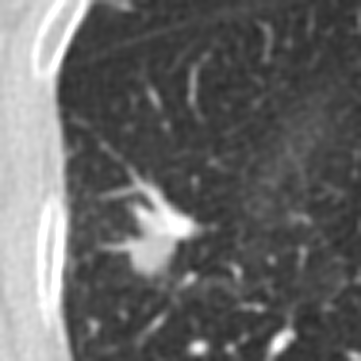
CT of the lungs, series of four enlarged axial images, cranial to caudal, lung window (level -450, width 1500 HU).
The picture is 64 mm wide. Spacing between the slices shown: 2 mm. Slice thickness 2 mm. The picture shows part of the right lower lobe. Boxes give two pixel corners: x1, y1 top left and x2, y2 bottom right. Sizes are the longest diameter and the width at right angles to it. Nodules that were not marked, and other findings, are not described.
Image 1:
This slice shows a solid nodule of about 0.9 x 0.7 cm in the right lower lobe. It is larger on the slices below. Position: x1=131 y1=230 x2=176 y2=275.
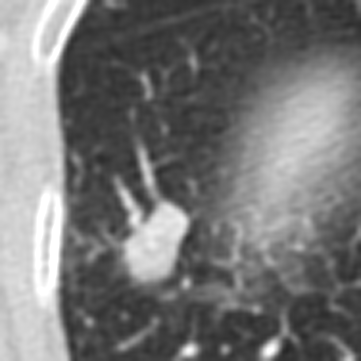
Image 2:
There is a solid nodule in the right lower lobe, measuring about 1.5 x 1.0 cm. Its bounding box is x1=123 y1=207 x2=187 y2=283.
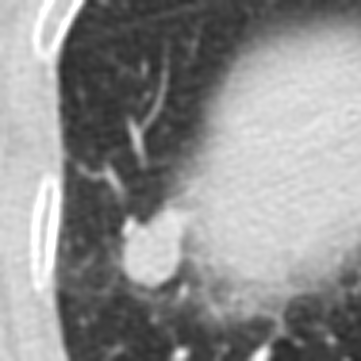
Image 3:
There is a solid nodule in the right lower lobe, measuring about 1.4 x 1.0 cm. It is of uniform soft-tissue density and hides the vessels within it. Location on the image: x1=123 y1=211 x2=183 y2=283.
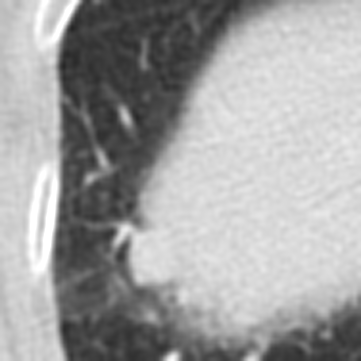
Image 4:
Solid nodule in the right lower lobe, about 1.0 x 0.8 cm. Location on the image: x1=131 y1=238 x2=172 y2=283.
Summary: Solid nodule in the right lower lobe. It has a volume of about 540 mm³ and a craniocaudal extent of 8 mm.